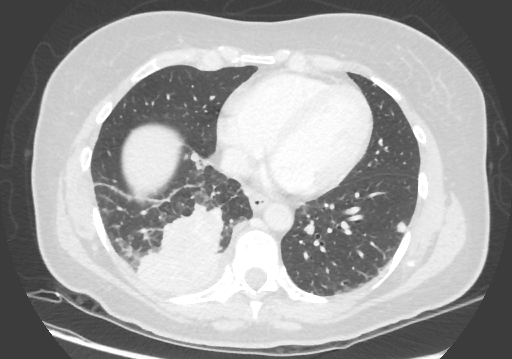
CT of the chest, contrast-enhanced, axial slice, lung window (level -600, width 1600 HU).
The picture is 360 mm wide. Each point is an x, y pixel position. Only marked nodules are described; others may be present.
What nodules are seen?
This slice shows three pulmonary lesions. (1) 74 by 50 mm solid lung mass in the right lung, posteriorly, at (189, 255). (2) 7 by 5 mm nodule in the right lung, at (195, 157). (3) Nodule, 6 mm, in the left lung, at (402, 228).